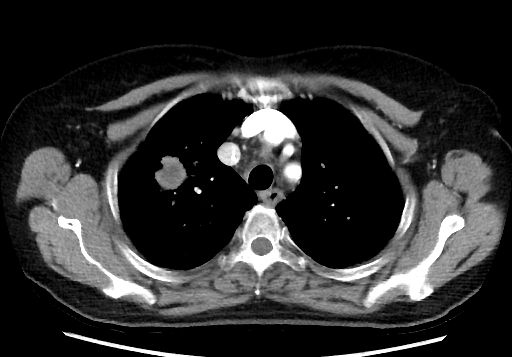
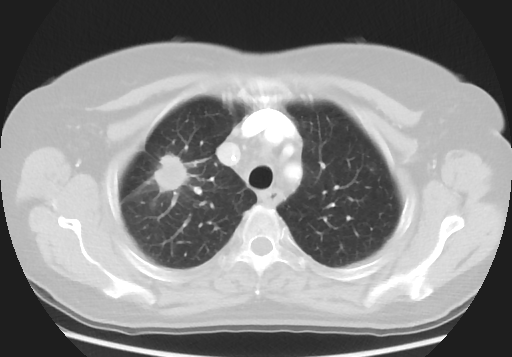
Thoracic CT, axial slice, shown in a soft-tissue window and a lung window.
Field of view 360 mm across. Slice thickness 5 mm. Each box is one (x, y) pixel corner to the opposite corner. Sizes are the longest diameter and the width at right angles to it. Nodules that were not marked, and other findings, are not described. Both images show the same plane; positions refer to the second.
FINDINGS: A solid lung nodule is seen in the right upper lung; it measures about 25 by 22 mm on this slice. It is of uniform soft-tissue density and hides the vessels within it. It is of soft-tissue attenuation, about 40 HU. Position: (155, 156) to (187, 189).
IMPRESSION: 25 mm solid lung nodule in the right upper lung.